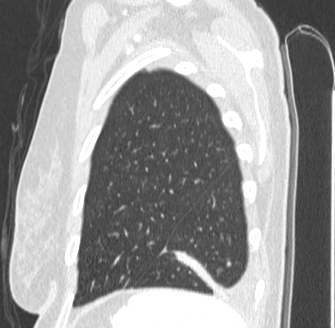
Thoracic CT, sagittal reformat, lung window.
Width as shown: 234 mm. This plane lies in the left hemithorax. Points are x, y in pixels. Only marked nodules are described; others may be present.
Description: This plane shows a nodule of about 5 mm in the basal zone of the left lung, posteriorly. Location on the image: (229, 263).
IMPRESSION: Basal zone of the left lung: nodule, 5 mm.